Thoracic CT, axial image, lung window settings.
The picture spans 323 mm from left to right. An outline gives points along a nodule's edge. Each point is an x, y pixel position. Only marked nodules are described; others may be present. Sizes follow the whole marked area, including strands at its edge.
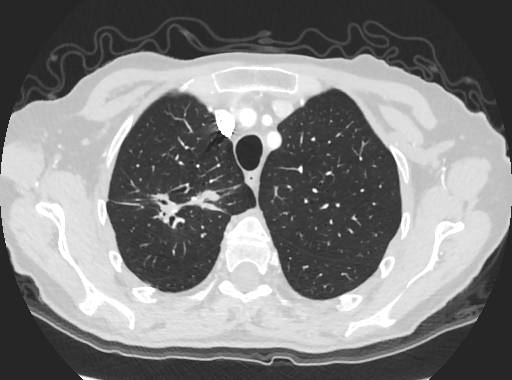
FINDINGS: There is an irregular solid mass in the right upper lobe, surrounded by aerated lung, measuring about 4.7 x 2.7 cm. Its edge follows (223, 212) (205, 201) (216, 201) (219, 198) (217, 193) (209, 190) (198, 193) (182, 205) (172, 201) (166, 193) (151, 195) (159, 204) (159, 217) (165, 223) (185, 205).
IMPRESSION: Solid mass in the right upper lobe, 4.7 cm. A lung mass over 3 cm is treated as cancer until proven otherwise and usually needs PET/CT and tissue sampling.